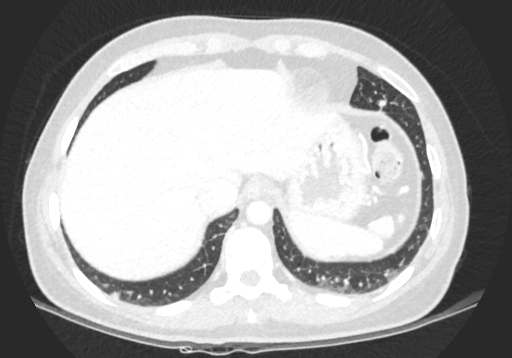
CT of the lungs with intravenous contrast, axial image, lung window settings.
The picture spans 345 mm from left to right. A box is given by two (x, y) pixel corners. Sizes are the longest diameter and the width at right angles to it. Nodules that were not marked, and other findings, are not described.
- Findings: Two nodules are seen on this slice. (1) 6 x 4 mm lung nodule in the right basal zone, posteriorly, within (112, 293)-(118, 300). (2) Lung nodule, 5 mm, in the left basal lung, anterior, within (380, 101)-(386, 106).
- Impression: Two pulmonary nodules, one in each lung, the largest 6 mm on this slice.